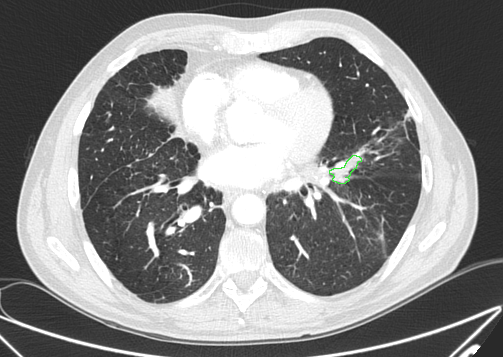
CT of the chest, contrast-enhanced, axial slice, lung window (level -550, width 1400 HU).
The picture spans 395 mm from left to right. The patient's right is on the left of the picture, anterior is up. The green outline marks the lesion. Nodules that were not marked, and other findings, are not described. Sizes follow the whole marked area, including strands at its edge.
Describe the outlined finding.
This slice shows an irregularly shaped solid nodule of about 2.7 x 1.4 cm in the left lung.